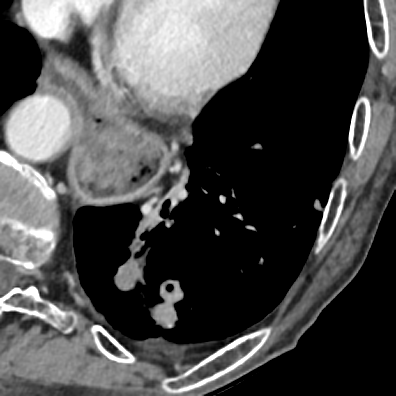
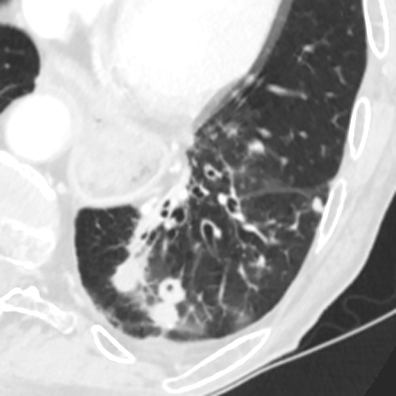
Chest CT, targeted axial image, mediastinal window, then lung window.
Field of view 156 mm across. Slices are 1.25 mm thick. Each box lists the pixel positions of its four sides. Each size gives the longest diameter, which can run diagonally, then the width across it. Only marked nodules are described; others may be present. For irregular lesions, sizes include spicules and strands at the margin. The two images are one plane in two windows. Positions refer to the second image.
{"findings": "This slice shows a group of merging nodules or irregular mass of about 53 x 29 mm in the lung.", "appearance": "It is of uniform soft-tissue density and hides the vessels within it. It is of soft-tissue attenuation, about 50 HU.", "position": "It lies within left=110, top=199, right=186, bottom=330."}